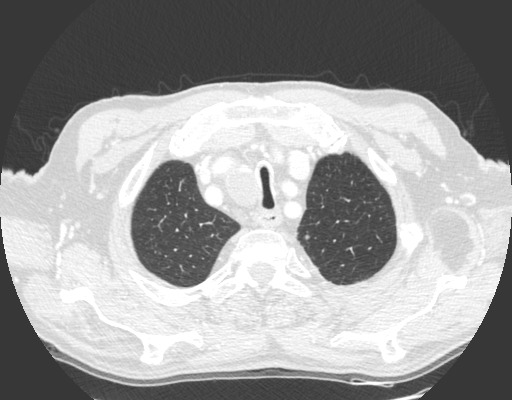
Chest CT, an overview slice, then enlarged views.
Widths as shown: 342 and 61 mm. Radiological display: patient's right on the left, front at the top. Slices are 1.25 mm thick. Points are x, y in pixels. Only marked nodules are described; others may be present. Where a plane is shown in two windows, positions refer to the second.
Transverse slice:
Nodule in the left apical lung, about 4 mm. Location on the image: (307, 236).
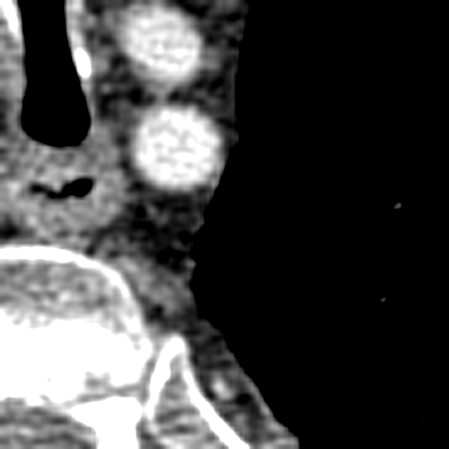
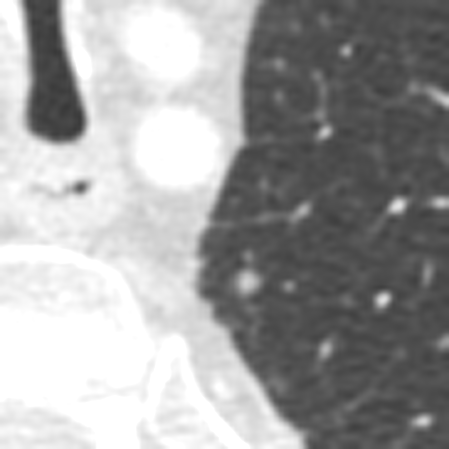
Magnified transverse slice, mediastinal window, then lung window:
Nodule in the lung, about 4 mm. Position: (247, 282).
Summary: Nodule in the left apical lung, up to 4 mm on these images.